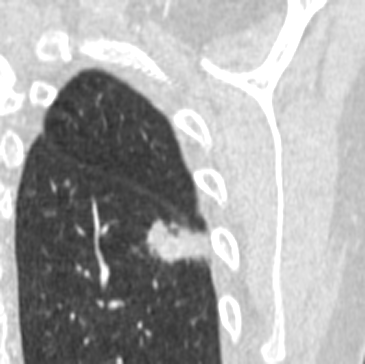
CT of the chest, coronal reformat, magnified, lung window (level -500, width 1500 HU).
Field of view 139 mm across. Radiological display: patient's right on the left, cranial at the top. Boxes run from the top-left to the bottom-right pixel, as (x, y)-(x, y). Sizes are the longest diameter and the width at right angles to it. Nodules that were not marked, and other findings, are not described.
An irregularly shaped solid nodule is seen in the lung; it measures about 26 by 18 mm on this plane. Location on the image: (148, 220)-(209, 266).